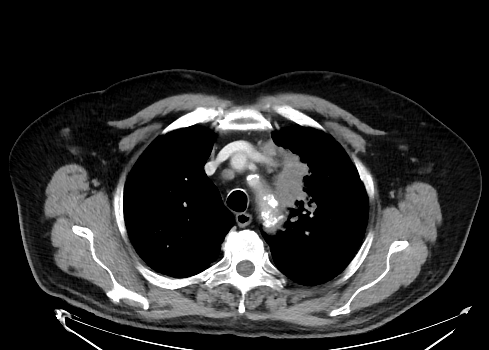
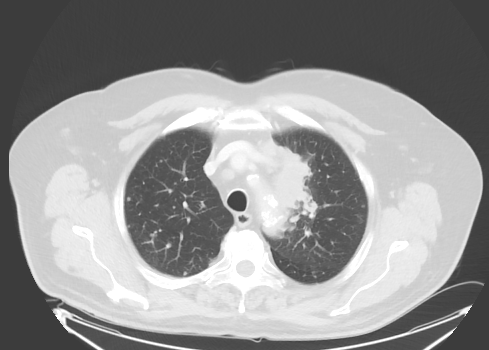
CT of the lungs, transverse slice, shown in a soft-tissue window and a lung window.
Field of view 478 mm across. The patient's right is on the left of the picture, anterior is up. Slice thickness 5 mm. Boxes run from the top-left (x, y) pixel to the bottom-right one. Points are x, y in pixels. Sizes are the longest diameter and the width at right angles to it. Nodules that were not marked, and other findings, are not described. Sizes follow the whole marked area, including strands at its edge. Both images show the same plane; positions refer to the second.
FINDINGS: At least seven lesions are seen on this slice. (1) Nodule, 4 mm, in the right upper zone, against the costal pleura, at (128, 226). (2) Nodule, 5 mm, in the upper zone of the right lung, close to the pleura, at (128, 198). (3) Nodule, 6 x 4 mm, in the upper zone of the right lung, posterior, surrounded by aerated lung, at (151, 235). (4) 6 x 4 mm nodule in the right upper zone, posterior, surrounded by aerated lung, within (164, 244) to (170, 247). (5) 4 mm nodule in the right upper zone, posteriorly, against the costal pleura, at (185, 273). (6) 91 x 55 mm group of merging nodules or irregular mass in the left upper zone, abutting the mediastinal or hilar structures, within (261, 144) to (316, 237). (7) 9 x 7 mm nodule in the left upper lung, away from the chest wall, within (305, 230) to (312, 237).
Impression: Multiple pulmonary lesions in both lungs, up to 91 mm here.